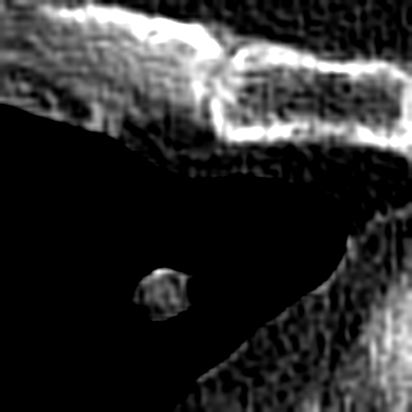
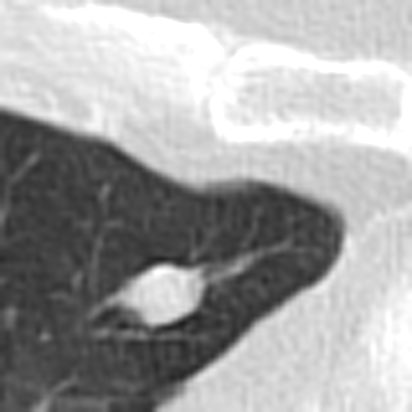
CT of the chest, magnified axial image, mediastinal window, then lung window.
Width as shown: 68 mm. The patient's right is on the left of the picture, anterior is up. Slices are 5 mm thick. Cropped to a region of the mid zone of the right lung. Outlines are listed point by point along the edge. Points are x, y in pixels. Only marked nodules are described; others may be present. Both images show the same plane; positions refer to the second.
Oval nodule in the mid zone of the right lung, surrounded by aerated lung, about 1.5 x 1.0 cm. Outline: 204,265 174,268 162,263 140,274 120,301 146,323 177,323 204,302.